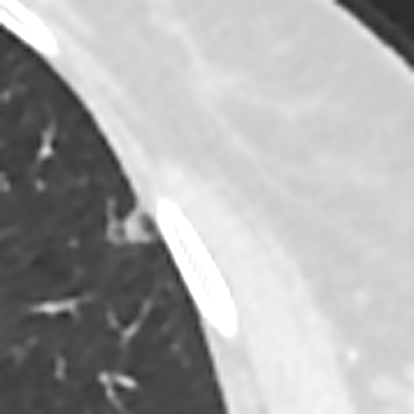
Chest CT, magnified transverse slice, lung window (level -550, width 1400 HU).
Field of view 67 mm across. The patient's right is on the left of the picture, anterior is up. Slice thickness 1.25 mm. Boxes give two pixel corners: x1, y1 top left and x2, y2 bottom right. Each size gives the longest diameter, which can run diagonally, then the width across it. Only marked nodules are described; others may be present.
- Findings: There is a solid nodule in the lung, measuring about 0.6 x 0.4 cm.
- Position: x1=126 y1=207 x2=152 y2=246.